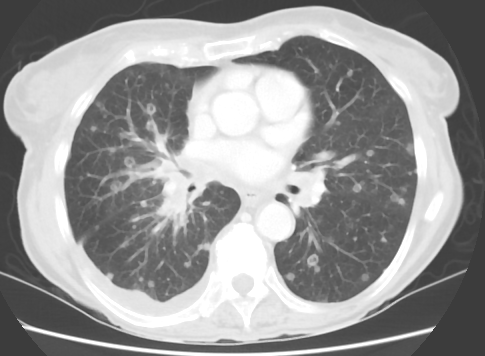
Thoracic CT, contrast-enhanced, axial slice, lung window.
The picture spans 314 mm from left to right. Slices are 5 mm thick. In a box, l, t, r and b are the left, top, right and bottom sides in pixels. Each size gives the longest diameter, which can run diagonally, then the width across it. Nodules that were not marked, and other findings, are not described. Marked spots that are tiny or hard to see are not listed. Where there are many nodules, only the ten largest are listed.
Description: This slice shows many nodules. (1) 9 mm nodule in the mid zone of the right lung, within l=111, t=181, r=122, b=193. (2) Nodule, 8 x 6 mm, in the right mid zone, within l=125, t=157, r=134, b=166. (3) 8 x 6 mm nodule in the right mid lung, anterior, surrounded by aerated lung, within l=147, t=104, r=155, b=115. (4) 10 x 7 mm nodule in the mid zone of the right lung, anteriorly, within l=146, t=118, r=156, b=132. (5) Nodule, 6 mm, in the right lung, posteriorly, peripheral, within l=146, t=280, r=155, b=287. (6) 9 x 6 mm nodule in the right mid lung, posterior, abutting the mediastinal or hilar structures, within l=197, t=242, r=210, b=251. (7) 12 x 9 mm nodule in the left mid lung, posterior, surrounded by aerated lung, within l=308, t=255, r=320, b=272. (8) Nodule, 10 x 5 mm, in the mid zone of the left lung, away from the chest wall, within l=353, t=181, r=364, b=191. (9) Nodule, 6 mm, in the left mid lung, posterior, close to the pleura, within l=361, t=274, r=369, b=280. (10) 10 x 5 mm nodule in the left mid zone, subpleural, within l=392, t=193, r=404, b=204.
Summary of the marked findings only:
Multiple pulmonary nodules in both lungs, up to 12 mm here.